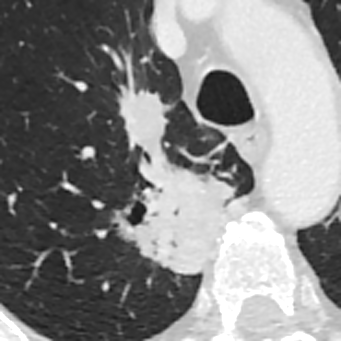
Thoracic CT, targeted axial slice, lung window settings.
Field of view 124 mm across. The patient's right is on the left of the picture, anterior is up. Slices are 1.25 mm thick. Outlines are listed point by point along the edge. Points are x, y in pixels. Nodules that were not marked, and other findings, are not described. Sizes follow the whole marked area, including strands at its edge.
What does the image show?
There is an irregular mass or group of merging nodules in the lung, against the mediastinum or hilum, measuring about 7.0 x 3.9 cm.
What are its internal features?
It is of uniform soft-tissue density and hides the vessels within it.
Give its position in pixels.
Its edge follows (130, 90) (122, 117) (151, 158) (144, 175) (162, 189) (145, 192) (147, 211) (159, 215) (136, 241) (147, 259) (189, 274) (220, 232) (233, 191) (171, 170) (159, 147) (163, 101).